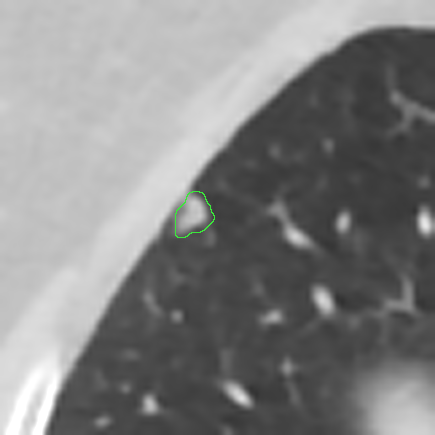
CT of the chest, magnified transverse slice, lung window settings.
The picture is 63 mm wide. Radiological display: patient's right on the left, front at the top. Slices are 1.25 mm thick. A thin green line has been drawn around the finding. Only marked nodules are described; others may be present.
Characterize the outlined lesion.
Nodule in the lung, in contact with the chest wall pleura, about 7 x 5 mm.